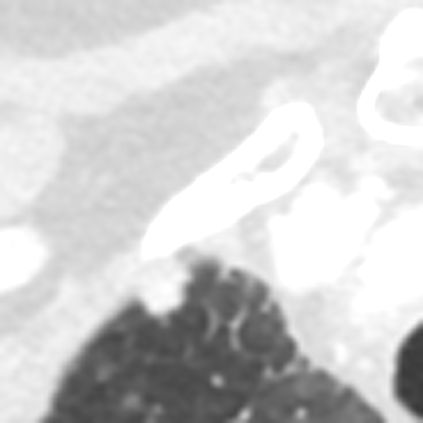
CT of the lungs, axial slice, magnified, lung window settings.
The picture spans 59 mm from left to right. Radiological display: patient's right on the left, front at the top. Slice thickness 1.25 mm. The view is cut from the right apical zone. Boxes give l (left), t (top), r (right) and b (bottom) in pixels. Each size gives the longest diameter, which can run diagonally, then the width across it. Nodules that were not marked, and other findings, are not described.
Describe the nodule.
This slice shows an oval solid lung nodule of about 1.0 x 0.6 cm in the apical zone of the right lung, abutting the pleura.
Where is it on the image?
Its bounding box is l=138, t=262, r=192, b=321.